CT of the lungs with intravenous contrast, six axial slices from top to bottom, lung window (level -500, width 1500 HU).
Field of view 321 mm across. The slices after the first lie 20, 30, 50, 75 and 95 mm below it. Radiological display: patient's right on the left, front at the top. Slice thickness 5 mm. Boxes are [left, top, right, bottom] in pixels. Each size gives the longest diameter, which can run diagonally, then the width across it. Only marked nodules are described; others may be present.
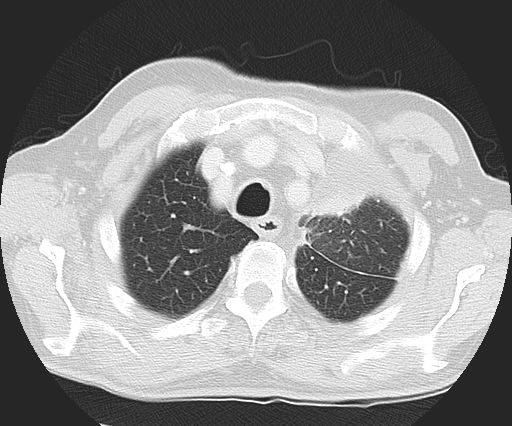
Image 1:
This slice shows a solid mass of about 4.9 x 4.2 cm in the left upper lobe, anterior. It is dense throughout, with no ground-glass part. Location on the image: [313, 148, 387, 217].
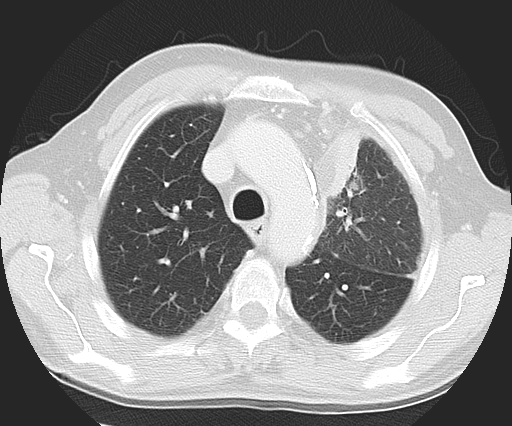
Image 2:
This slice shows a solid mass of about 4.6 x 2.2 cm in the left upper lobe, anteriorly. Its bounding box is [317, 130, 361, 198].
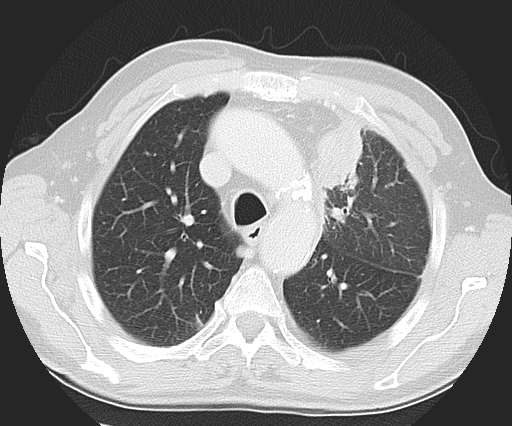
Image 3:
A solid mass is seen in the left upper lobe, anterior; it measures about 4.6 x 2.7 cm on this slice. Its bounding box is [318, 124, 361, 188].
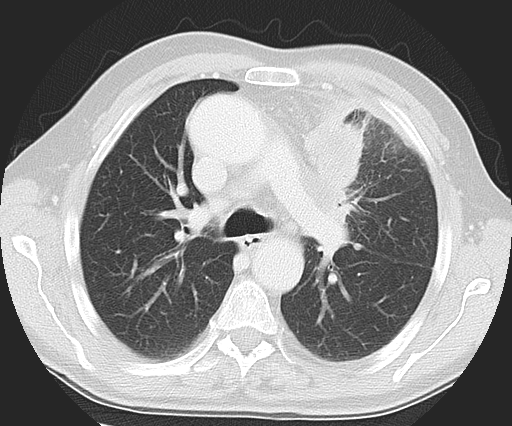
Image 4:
A solid mass is seen in the left upper lobe, anteriorly; it measures about 6.8 x 3.5 cm on this slice. It lies within [304, 111, 361, 219].
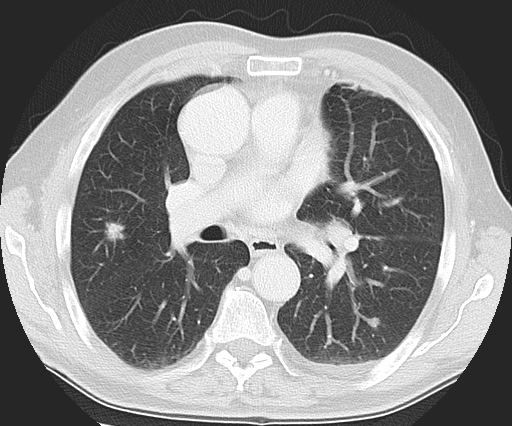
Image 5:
A nodule is seen in the right mid zone, surrounded by aerated lung; it measures about 1.3 x 1.3 cm on this slice. Position: [107, 225, 124, 241].
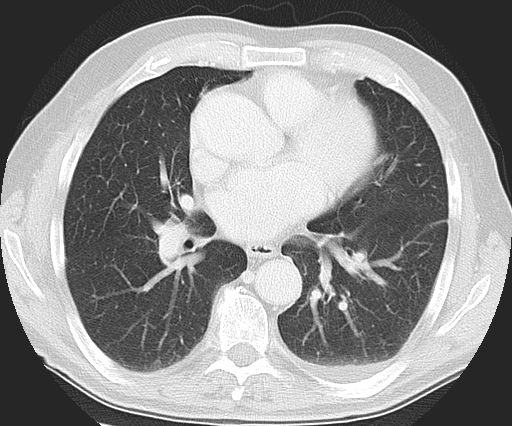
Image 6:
No nodule is recorded at this level.
Summary: Two lesions are seen on these slices, one in each lung.